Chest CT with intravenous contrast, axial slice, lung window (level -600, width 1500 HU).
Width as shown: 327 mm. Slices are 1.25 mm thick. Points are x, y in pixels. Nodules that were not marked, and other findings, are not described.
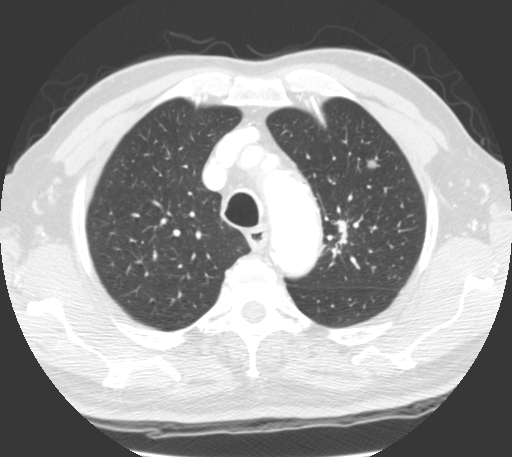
Findings: This slice shows two pulmonary nodules. (1) 16 by 7 mm solid mass in the left apical zone, at (343, 228). (2) Solid nodule, 7 mm, in the upper zone of the left lung, anteriorly, at (372, 166).
Impression: Two pulmonary nodules in the left lung, the largest 16 mm on this slice.